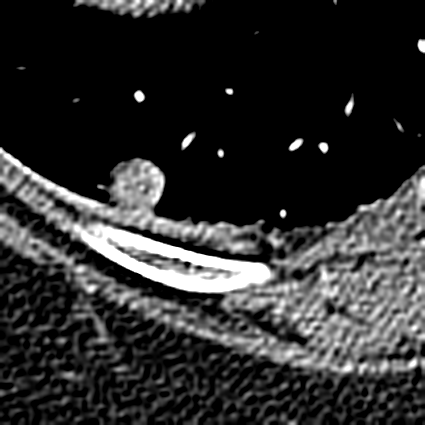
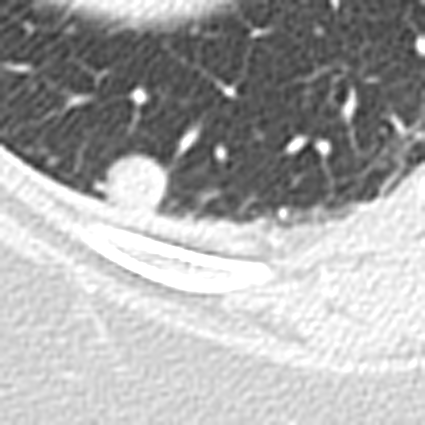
Chest CT, enlarged axial slice, mediastinal window, then lung window.
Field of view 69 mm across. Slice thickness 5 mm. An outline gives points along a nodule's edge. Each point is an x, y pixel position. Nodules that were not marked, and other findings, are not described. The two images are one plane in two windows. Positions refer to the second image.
Description: A round solid nodule is seen in the lung, in contact with the chest wall pleura; it measures about 1.2 x 1.1 cm on this slice. Outline: 104,170 99,195 109,205 155,214 168,199 168,171 150,157 122,157.
IMPRESSION: Solid nodule in the lung, 1.2 cm.